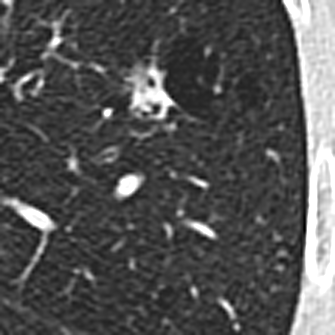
Chest CT, magnified axial slice, lung window.
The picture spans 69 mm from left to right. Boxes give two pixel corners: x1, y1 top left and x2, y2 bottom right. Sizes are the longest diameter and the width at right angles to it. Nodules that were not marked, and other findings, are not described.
This slice shows a part-solid nodule of about 11 by 9 mm in the lung. It lies within x1=130 y1=65 x2=171 y2=111.